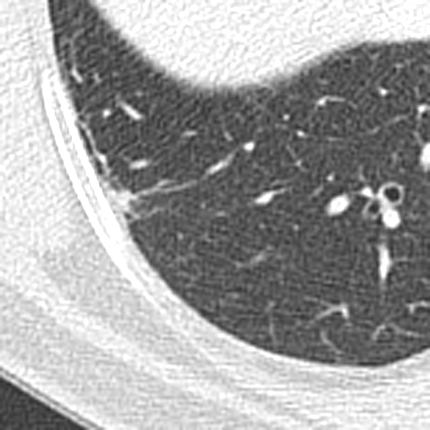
CT of the chest, series of five magnified axial images, cranial to caudal, lung window settings.
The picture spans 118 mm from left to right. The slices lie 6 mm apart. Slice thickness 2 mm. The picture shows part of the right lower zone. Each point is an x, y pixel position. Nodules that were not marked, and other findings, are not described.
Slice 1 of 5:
Solid mass in the lower zone of the right lung, about 7 mm. It is larger on the slices above. It lies at (123, 199).
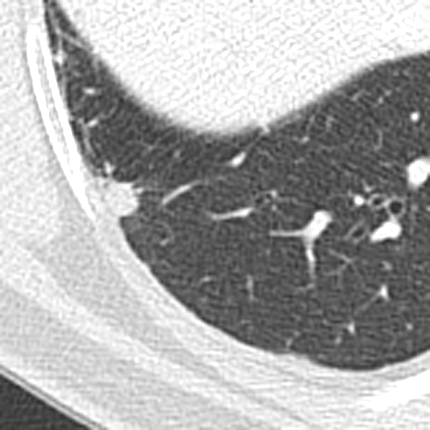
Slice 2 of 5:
This slice shows a solid mass of about 12 x 9 mm in the right lower zone. It is larger on the slices above.
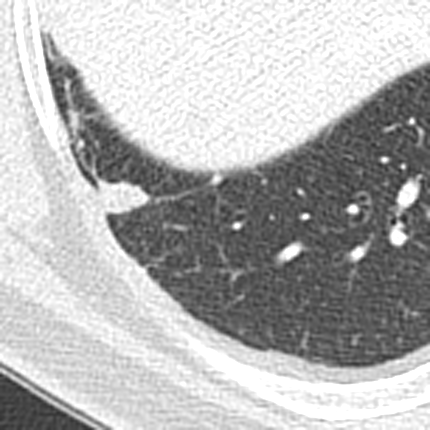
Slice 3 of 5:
A solid mass is seen in the right lower zone; it measures about 15 x 10 mm on this slice. It is larger on the slices above.
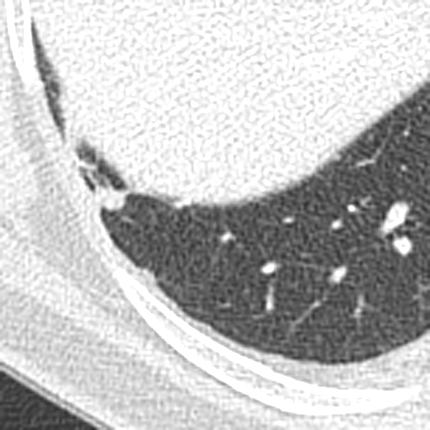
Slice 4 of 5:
Solid mass in the right lower lung, about 9 mm. It is larger on the slices above. Location on the image: (112, 200).
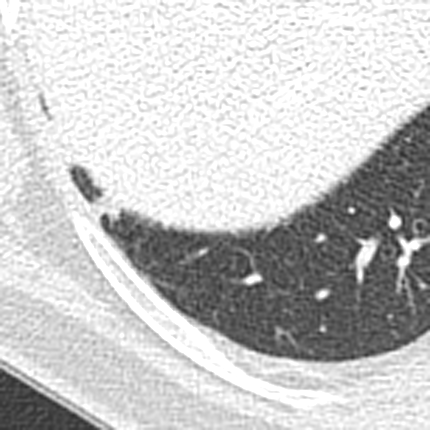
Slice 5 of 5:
Solid mass in the lower zone of the right lung, about 10 x 6 mm. This slice passes near its lower edge. Location on the image: (106, 206).
Conclusion: Mass in the right lower lung, up to 15 mm on these images.